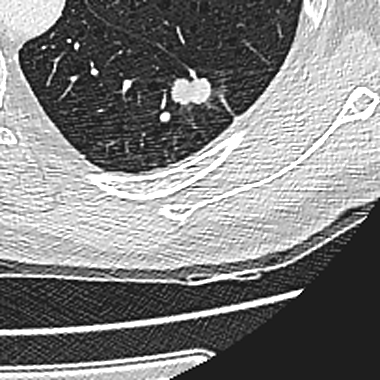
Chest CT, four magnified axial slices from top to bottom, lung window settings.
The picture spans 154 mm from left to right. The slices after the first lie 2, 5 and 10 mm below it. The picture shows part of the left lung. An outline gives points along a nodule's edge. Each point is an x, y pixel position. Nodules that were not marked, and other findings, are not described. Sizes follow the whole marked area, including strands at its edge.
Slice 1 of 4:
There is a mass in the left lung, measuring about 17 by 13 mm. Outline: (209, 80) (204, 78) (192, 82) (176, 82) (172, 89) (173, 100) (181, 103) (187, 103) (188, 100) (194, 103) (206, 101) (211, 96).
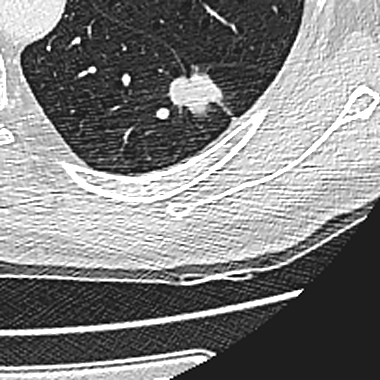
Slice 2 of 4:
There is a mass in the left lung, measuring about 22 by 17 mm. Outline: (208, 75) (197, 75) (192, 78) (184, 76) (174, 80) (170, 87) (170, 98) (176, 107) (187, 107) (197, 114) (203, 111) (208, 103) (221, 101) (223, 97) (221, 87).
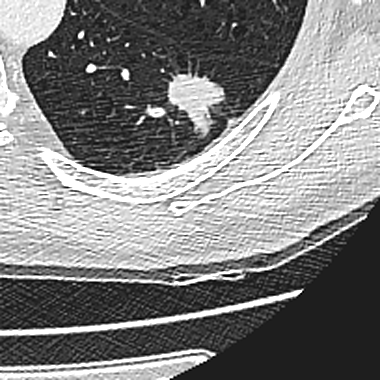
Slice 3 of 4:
Mass in the left lung, about 28 by 22 mm. Outline: (174, 75) (168, 99) (178, 111) (185, 111) (193, 125) (205, 137) (211, 127) (210, 110) (220, 105) (224, 99) (222, 87) (215, 84) (210, 77).
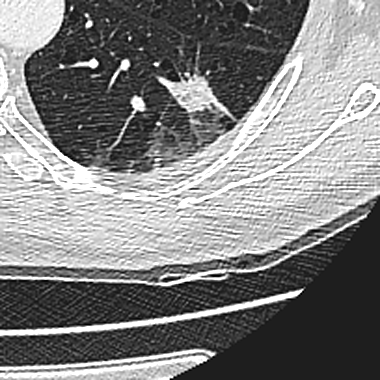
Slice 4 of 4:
A mass is seen in the left lung; it measures about 37 by 16 mm on this slice. Its outline runs through (157, 77) (172, 100) (192, 116) (212, 108) (218, 114) (235, 123) (230, 112) (213, 91) (209, 80) (202, 75) (194, 75) (187, 82) (182, 77) (179, 77) (177, 82).
Conclusion: Mass in the left lung, up to 37 mm on these images.